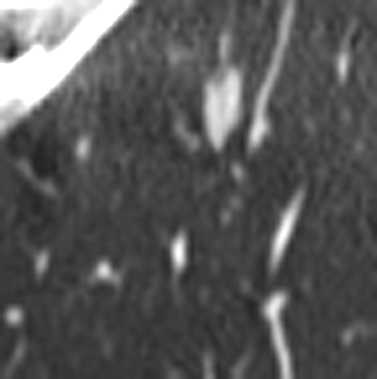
CT of the lungs, sagittal reformatted image, magnified, lung window settings.
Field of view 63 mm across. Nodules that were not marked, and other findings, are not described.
Findings: A solid nodule is seen in the lung; it measures about 13 x 7 mm on this plane.
IMPRESSION: Solid nodule in the lung, 13 mm.